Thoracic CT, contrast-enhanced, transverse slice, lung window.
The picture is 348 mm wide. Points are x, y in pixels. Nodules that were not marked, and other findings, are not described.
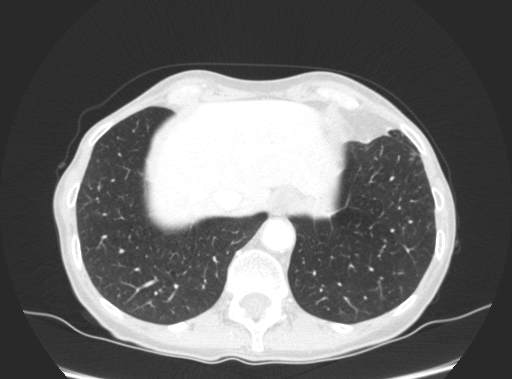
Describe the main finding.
Irregular nodule or cluster of touching nodules in the lower zone of the left lung, anteriorly, abutting the pleura, about 7 by 5 mm.
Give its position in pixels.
Location on the image: (413, 153).